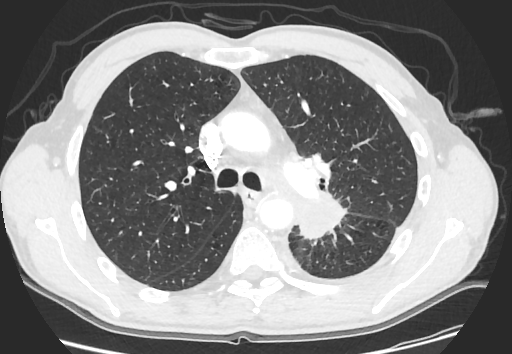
CT of the chest, contrast-enhanced, axial image, lung window settings.
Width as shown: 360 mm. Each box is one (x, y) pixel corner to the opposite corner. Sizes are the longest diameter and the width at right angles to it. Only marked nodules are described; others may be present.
FINDINGS: This slice shows a solid mass of about 36 x 34 mm in the left lung, posteriorly. It lies within (294, 191) to (345, 239).